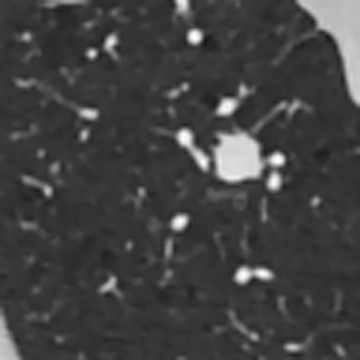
CT of the lungs, five enlarged axial slices from top to bottom, lung window settings.
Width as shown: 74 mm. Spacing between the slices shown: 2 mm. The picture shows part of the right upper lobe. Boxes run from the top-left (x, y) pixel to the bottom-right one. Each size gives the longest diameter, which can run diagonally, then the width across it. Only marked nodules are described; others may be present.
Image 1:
This slice shows a solid nodule of about 13 x 11 mm in the right upper lobe, surrounded by aerated lung. It is of uniform soft-tissue density and hides the vessels within it. Location on the image: (214, 131) to (265, 183).
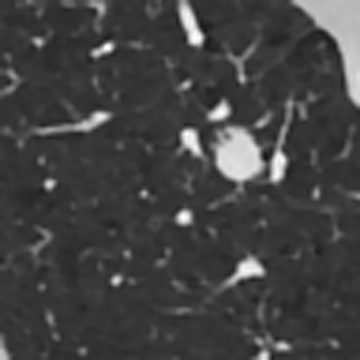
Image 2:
This slice shows a solid nodule of about 12 x 10 mm in the right upper lobe, away from the chest wall. Position: (214, 128) to (268, 183).
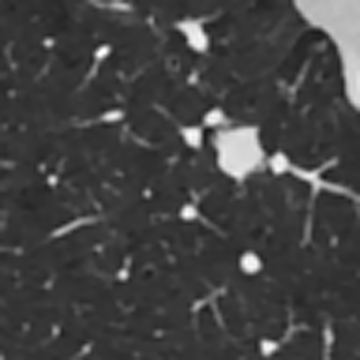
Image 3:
Solid nodule in the right upper lobe, surrounded by aerated lung, about 13 x 12 mm. Its bounding box is (210, 128) to (269, 186).
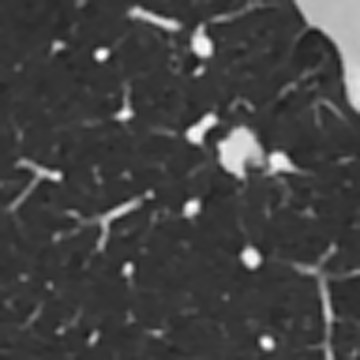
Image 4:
A solid nodule is seen in the right upper lobe; it measures about 10 x 10 mm on this slice. Position: (219, 128) to (265, 178).
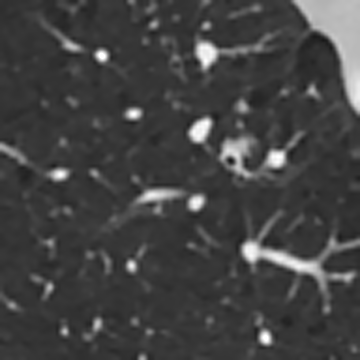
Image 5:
This slice shows a solid nodule of about 7 mm in the right upper lobe. This slice passes near its lower edge. Its bounding box is (221, 136) to (254, 163).
Impression: Solid nodule in the right upper lobe, up to 13 mm on these images.